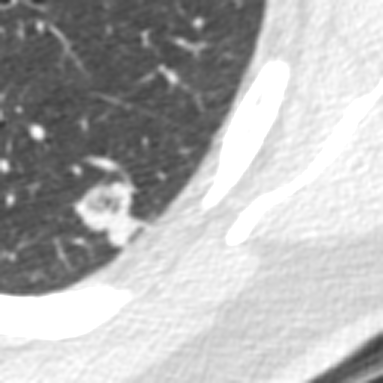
Chest CT, magnified axial image, lung window settings.
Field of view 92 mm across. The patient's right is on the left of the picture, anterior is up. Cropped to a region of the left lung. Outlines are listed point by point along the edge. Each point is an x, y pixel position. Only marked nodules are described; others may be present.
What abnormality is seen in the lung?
There is a solid lung nodule in the left lung, abutting the pleura, measuring about 1.6 x 1.5 cm.
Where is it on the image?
Its edge follows 89,192 77,207 80,219 93,232 104,232 110,246 125,246 142,226 139,221 129,219 134,189 101,186.